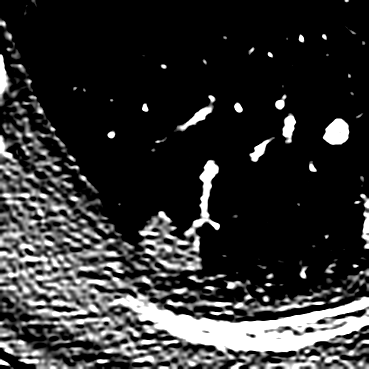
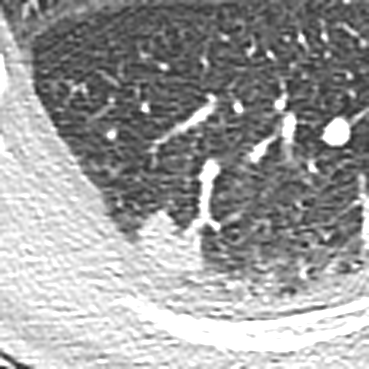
CT of the lungs, one nodule in several planes.
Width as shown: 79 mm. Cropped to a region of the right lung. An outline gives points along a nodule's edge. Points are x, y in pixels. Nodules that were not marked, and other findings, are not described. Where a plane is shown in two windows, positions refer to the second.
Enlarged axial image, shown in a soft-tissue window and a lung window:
There is a solid nodule in the right lung, in contact with the chest wall pleura, measuring about 16 x 12 mm. On the soft-tissue window it remains visible, about 30 HU. Its outline runs through (150, 217) (140, 231) (140, 242) (147, 253) (169, 272) (196, 275) (199, 233) (178, 228) (166, 213).
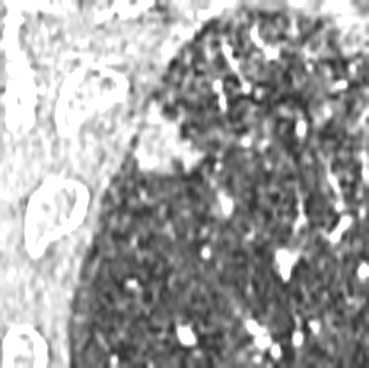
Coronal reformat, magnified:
The nodule measures about 15 x 13 mm here. Its edge follows (149, 112) (147, 124) (138, 130) (134, 143) (137, 165) (175, 168) (180, 163) (197, 162) (198, 153) (178, 138) (177, 119) (168, 111).
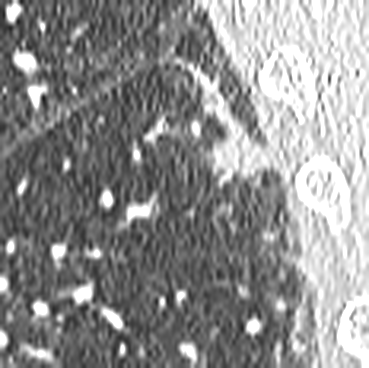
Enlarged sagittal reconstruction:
At this level it is about 14 x 11 mm. Its outline runs through (222, 111) (223, 138) (215, 149) (213, 167) (258, 168) (259, 142) (251, 138) (235, 111).
Conclusion: Solid nodule in the right lung. It has a volume of about 800 mm³ and a craniocaudal extent of 12 mm.